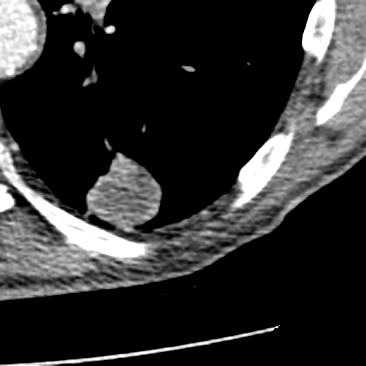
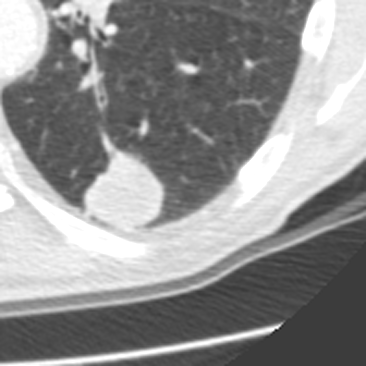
Thoracic CT, one mass in several planes.
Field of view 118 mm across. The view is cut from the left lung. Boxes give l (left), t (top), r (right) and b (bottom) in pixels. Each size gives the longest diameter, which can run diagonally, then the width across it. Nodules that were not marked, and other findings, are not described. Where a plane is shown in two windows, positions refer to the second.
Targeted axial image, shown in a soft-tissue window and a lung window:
This slice shows a rounded solid mass of about 27 by 26 mm in the left lung, against the costal pleura. It is of uniform soft-tissue density and hides the vessels within it. It is of soft-tissue attenuation, about 30 HU. It lies within l=85, t=148, r=165, b=230.
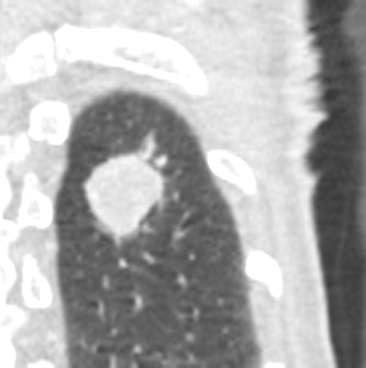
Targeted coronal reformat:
A solid mass is seen in the left lung; it measures about 37 by 24 mm on this plane. It lies within l=84, t=132, r=167, b=235.
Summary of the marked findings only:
Solid mass in the left lung. It is 27 by 26 mm at its widest and spans 34 mm craniocaudally.